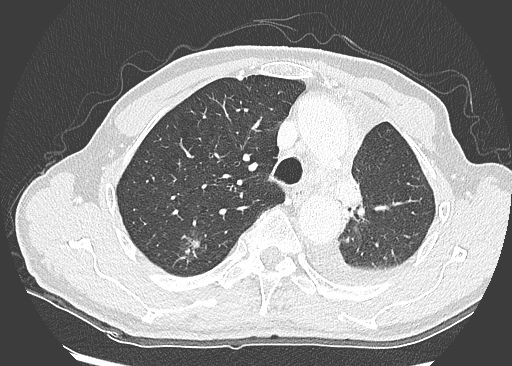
CT of the chest, transverse slice, lung window (level -600, width 1600 HU).
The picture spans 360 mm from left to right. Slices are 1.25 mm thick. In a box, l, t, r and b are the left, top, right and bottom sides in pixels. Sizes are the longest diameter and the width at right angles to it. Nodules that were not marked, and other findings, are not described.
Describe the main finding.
This slice shows a subsolid nodule of about 1.0 x 0.8 cm in the right upper zone, posteriorly.
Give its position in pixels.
It lies within l=189, t=238, r=202, b=248.